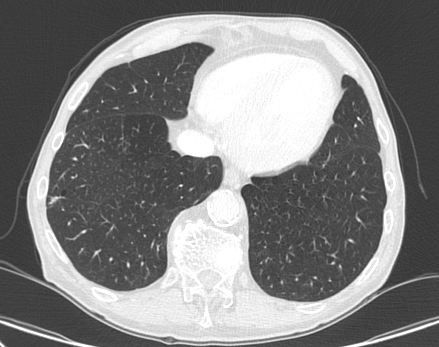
Thoracic CT, contrast-enhanced, axial slice, lung window settings.
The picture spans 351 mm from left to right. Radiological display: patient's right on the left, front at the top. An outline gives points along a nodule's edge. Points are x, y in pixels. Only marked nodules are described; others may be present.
- Findings: Cluster of touching nodules or irregular nodule in the right lower lobe, about 14 x 6 mm.
- Position: Its outline runs through (50, 203) (55, 199) (65, 198) (66, 196) (50, 197).